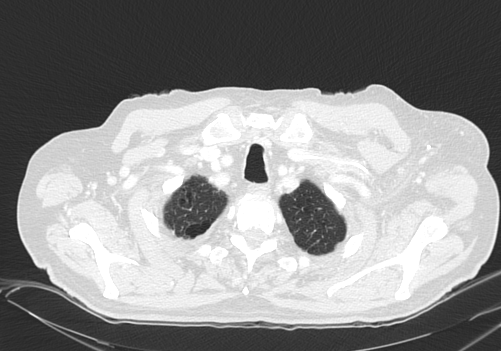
Chest CT with intravenous contrast, series of six axial images, cranial to caudal, lung window settings.
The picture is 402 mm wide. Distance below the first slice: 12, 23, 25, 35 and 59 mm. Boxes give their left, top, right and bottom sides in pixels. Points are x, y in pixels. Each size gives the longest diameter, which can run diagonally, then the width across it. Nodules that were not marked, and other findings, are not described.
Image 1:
No marked nodule on this slice.
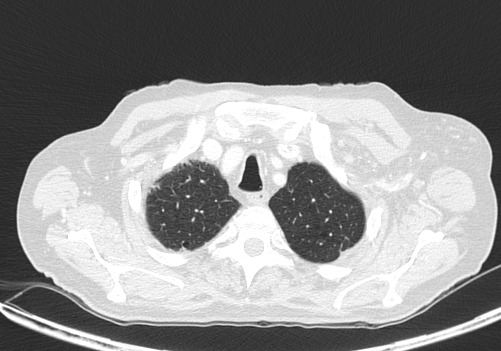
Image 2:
No marked nodule on this slice.
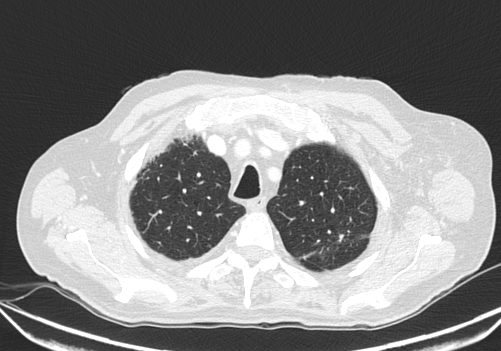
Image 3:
There is a solid nodule in the left upper lung, measuring about 0.4 x 0.3 cm. Location on the image: (341, 237).
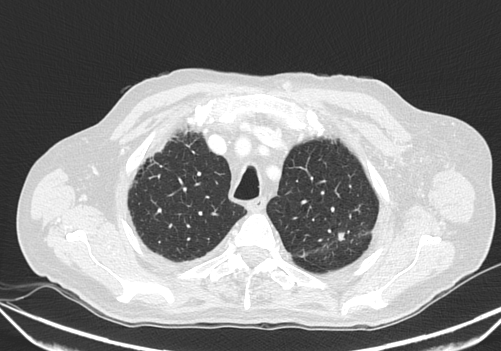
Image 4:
A solid nodule is seen in the upper zone of the left lung; it measures about 0.7 x 0.5 cm on this slice. Location on the image: left=339, top=234, right=345, bottom=241.
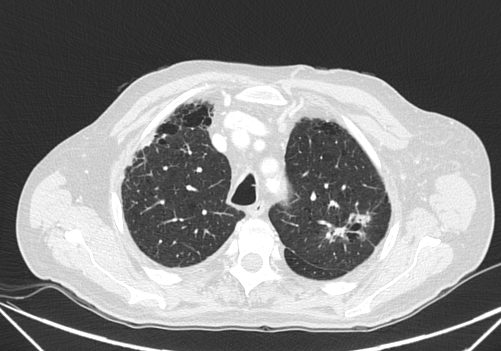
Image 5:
This slice shows two pulmonary nodules. (1) 0.9 x 0.5 cm solid nodule in the left upper zone, within left=335, top=228, right=345, bottom=234. (2) 1.3 x 1.0 cm nodule in the left upper lobe, within left=355, top=215, right=370, bottom=225.
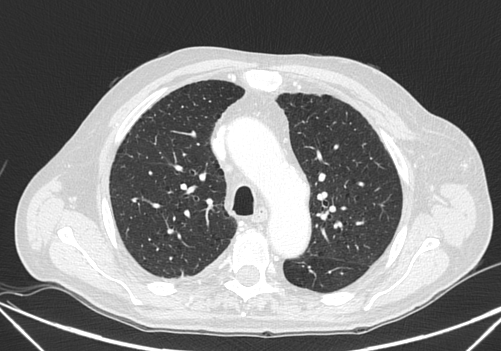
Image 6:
No nodule is recorded at this level.
Impression: These slices show two nodules in the left lung.